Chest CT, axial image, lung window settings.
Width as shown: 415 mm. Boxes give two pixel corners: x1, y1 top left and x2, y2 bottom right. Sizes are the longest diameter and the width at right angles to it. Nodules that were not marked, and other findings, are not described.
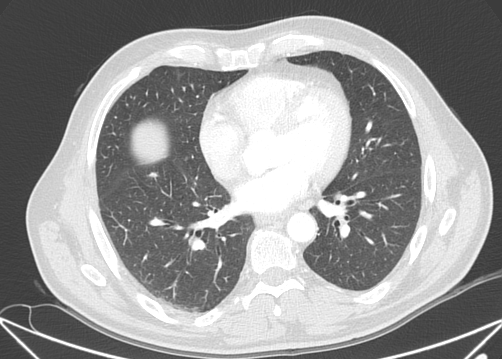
Lung nodule in the right lung, about 7 by 5 mm. Position: x1=149 y1=172 x2=157 y2=177.